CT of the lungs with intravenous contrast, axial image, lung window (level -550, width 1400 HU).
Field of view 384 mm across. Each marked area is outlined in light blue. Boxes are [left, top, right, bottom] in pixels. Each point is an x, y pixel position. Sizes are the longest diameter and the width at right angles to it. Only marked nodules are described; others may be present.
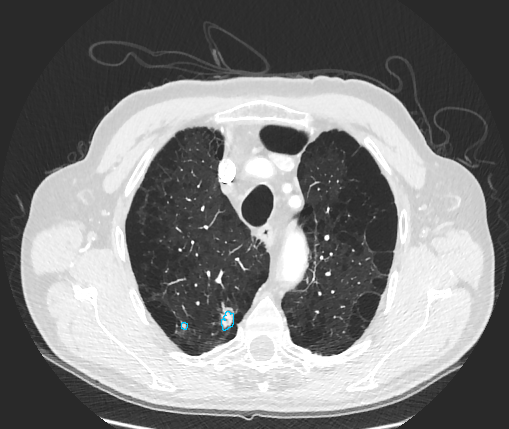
Two nodules are seen on this slice. (1) 0.4 x 0.4 cm nodule in the right upper lung, posterior, at (184, 325). (2) Solid nodule, 1.4 x 0.8 cm, in the right upper lung, posteriorly, within [222, 312, 232, 329].